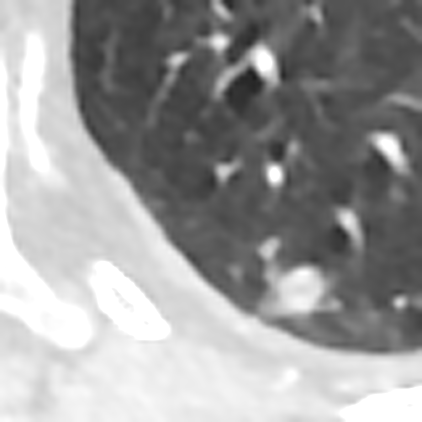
Thoracic CT, transverse slice, magnified, lung window settings.
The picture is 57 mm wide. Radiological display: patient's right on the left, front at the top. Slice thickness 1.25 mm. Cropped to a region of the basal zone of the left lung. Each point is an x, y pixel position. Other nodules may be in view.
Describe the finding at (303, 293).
Solid nodule in the basal zone of the left lung, close to the pleura, about 7 mm. It is of uniform soft-tissue density and hides the vessels within it.